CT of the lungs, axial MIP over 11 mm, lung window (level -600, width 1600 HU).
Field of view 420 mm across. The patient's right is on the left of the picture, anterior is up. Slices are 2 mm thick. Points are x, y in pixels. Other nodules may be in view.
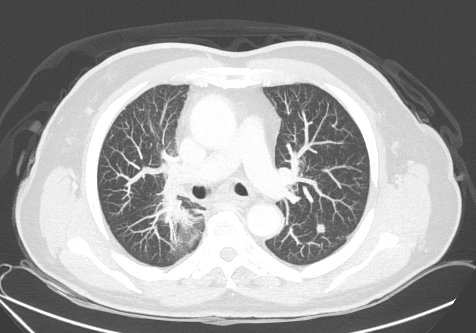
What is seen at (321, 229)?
Solid nodule in the left lung, posterior, about 8 mm.